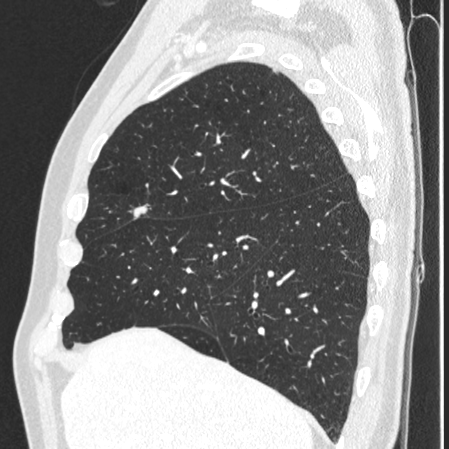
CT of the chest, sagittal reconstruction, lung window.
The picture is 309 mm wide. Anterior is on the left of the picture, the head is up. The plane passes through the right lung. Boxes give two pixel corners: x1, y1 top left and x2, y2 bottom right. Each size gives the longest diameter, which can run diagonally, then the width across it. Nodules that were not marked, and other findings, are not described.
On this image: Solid lung nodule in the right mid zone, anterior, about 1.2 x 0.8 cm. It lies within x1=134 y1=205 x2=147 y2=217.